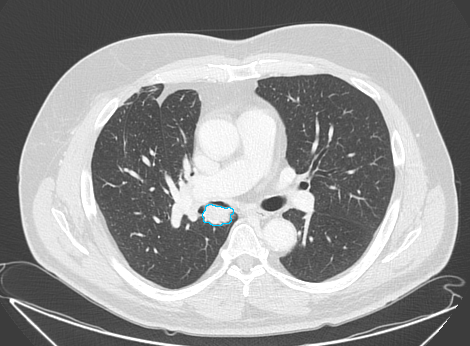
CT of the chest, contrast-enhanced, transverse slice, lung window settings.
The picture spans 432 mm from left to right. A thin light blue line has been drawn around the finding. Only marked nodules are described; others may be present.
A solid lung mass is seen in the right mid zone, abutting the mediastinal or hilar structures; it measures about 28 x 21 mm on this slice. It is of uniform soft-tissue density and hides the vessels within it.